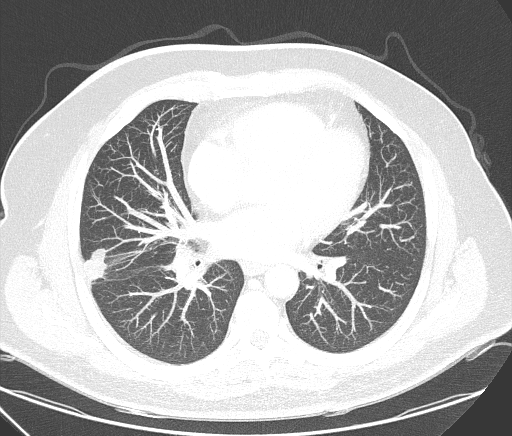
Thoracic CT with intravenous contrast, 10 mm axial MIP, lung window (level -600, width 1500 HU).
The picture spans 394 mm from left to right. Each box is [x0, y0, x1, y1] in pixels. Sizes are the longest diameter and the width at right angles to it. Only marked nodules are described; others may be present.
A solid nodule is seen in the right mid zone; it measures about 31 x 18 mm on this projection. It lies within [84, 248, 107, 285].